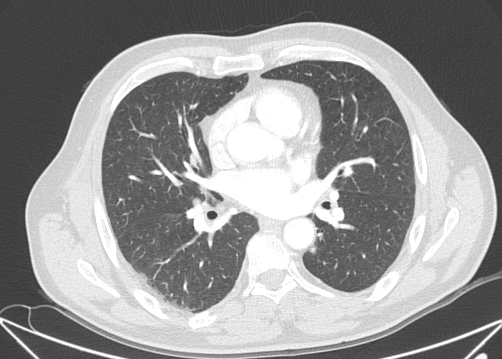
CT of the lungs, axial slice, lung window settings.
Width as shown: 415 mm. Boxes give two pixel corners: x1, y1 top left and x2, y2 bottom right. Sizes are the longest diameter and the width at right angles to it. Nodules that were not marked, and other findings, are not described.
Findings: This slice shows a solid lesion of about 7 mm in the left mid zone, posterior. It is larger on the slices above. Position: x1=309 y1=247 x2=317 y2=254.